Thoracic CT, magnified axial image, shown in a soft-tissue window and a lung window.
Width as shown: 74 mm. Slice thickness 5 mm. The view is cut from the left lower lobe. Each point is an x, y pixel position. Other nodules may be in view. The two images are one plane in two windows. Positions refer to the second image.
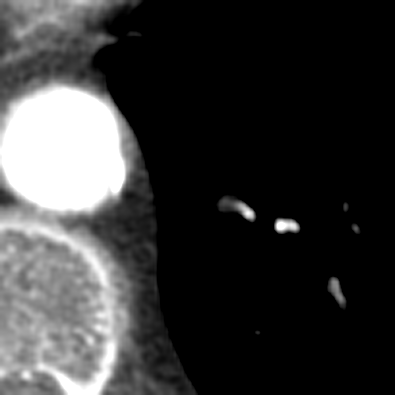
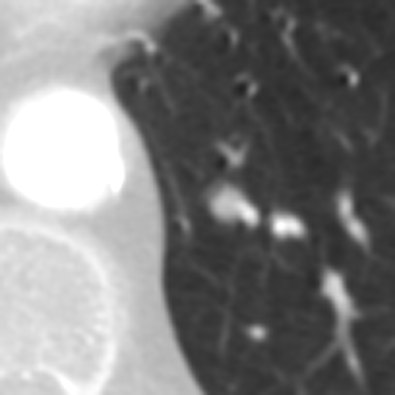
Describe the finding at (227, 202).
Rounded lesion in the left lower lobe, peripheral, about 0.7 x 0.7 cm.